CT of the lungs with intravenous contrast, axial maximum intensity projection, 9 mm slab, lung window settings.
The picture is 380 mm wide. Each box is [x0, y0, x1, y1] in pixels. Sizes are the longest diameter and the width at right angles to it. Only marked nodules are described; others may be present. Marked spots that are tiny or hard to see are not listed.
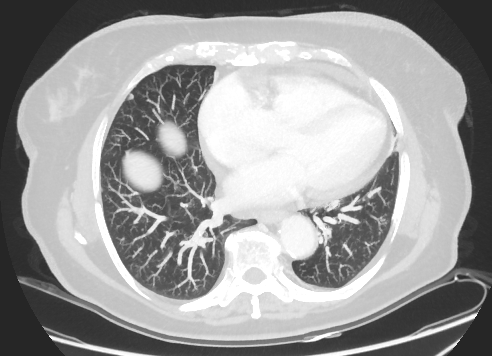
- Findings: A nodule is seen in the lower zone of the right lung, anteriorly; it measures about 8 by 5 mm on this projection.
- Position: It lies within [126, 93, 134, 101].